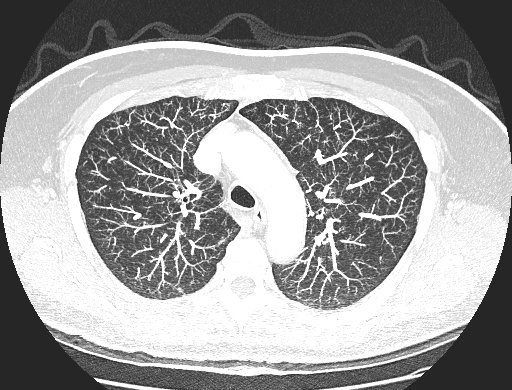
CT of the lungs, axial maximum intensity projection, 10 mm slab, lung window (level -500, width 1500 HU).
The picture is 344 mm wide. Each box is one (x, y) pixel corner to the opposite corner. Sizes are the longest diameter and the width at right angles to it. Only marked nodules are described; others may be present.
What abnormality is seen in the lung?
Lung nodule in the right upper zone, about 0.9 x 0.5 cm.
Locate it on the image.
Its bounding box is (218, 236) to (228, 246).